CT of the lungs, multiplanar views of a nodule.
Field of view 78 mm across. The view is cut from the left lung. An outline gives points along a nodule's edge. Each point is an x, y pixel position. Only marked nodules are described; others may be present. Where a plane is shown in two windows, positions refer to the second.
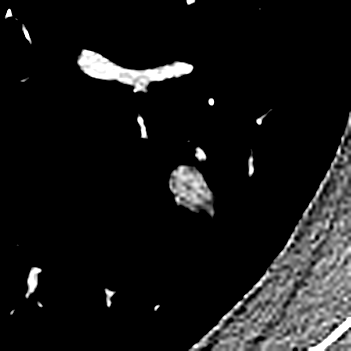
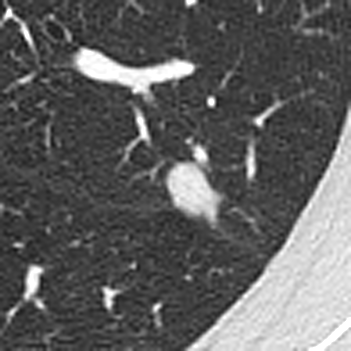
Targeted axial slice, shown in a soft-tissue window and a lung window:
A solid nodule is seen in the left lung; it measures about 15 x 9 mm on this slice. It is dense throughout, with no ground-glass part. Its edge follows (185, 161) (168, 175) (172, 198) (178, 207) (213, 224) (221, 212) (221, 202) (210, 180) (192, 162).
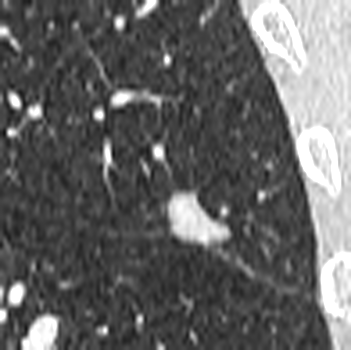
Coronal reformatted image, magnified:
Solid nodule in the left lung, about 14 x 9 mm. Its outline runs through (173, 199) (170, 228) (174, 236) (190, 242) (218, 242) (226, 234) (191, 198).
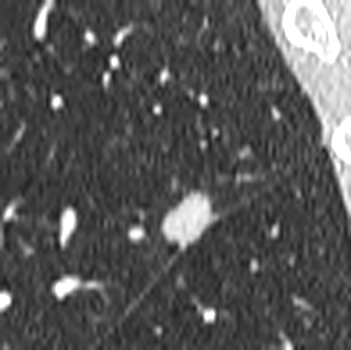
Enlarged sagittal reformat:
A solid nodule is seen in the left lung; it measures about 12 x 9 mm on this plane. Outline: (205, 198) (185, 198) (169, 210) (163, 221) (166, 235) (175, 242) (189, 242) (216, 217) (213, 205).
Impression: Solid nodule in the left lung. It measures 15 x 9 mm on its widest slice and 10 mm from top to bottom, volume about 750 mm³.